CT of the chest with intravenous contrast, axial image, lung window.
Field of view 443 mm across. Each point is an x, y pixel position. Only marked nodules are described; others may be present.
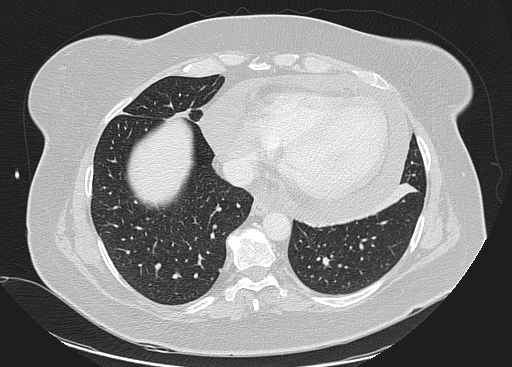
FINDINGS: This slice shows three pulmonary nodules. (1) Nodule, 3 mm, in the basal zone of the right lung, posteriorly, at (212, 279). (2) 4 mm nodule in the basal zone of the left lung, posteriorly, away from the chest wall, at (332, 256). (3) 4 mm nodule in the left basal lung, posterior, at (339, 266).
Conclusion: Multiple pulmonary nodules in both lungs, up to 4 mm here.